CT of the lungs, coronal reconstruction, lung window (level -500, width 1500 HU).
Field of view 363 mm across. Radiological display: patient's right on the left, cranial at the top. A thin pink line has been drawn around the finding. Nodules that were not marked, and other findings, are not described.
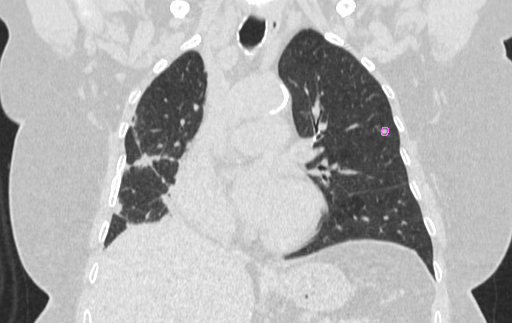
Description: A pulmonary nodule is seen in the left lung; it measures about 5 mm on this plane.
Impression: Pulmonary nodule in the left lung, 5 mm in average diameter.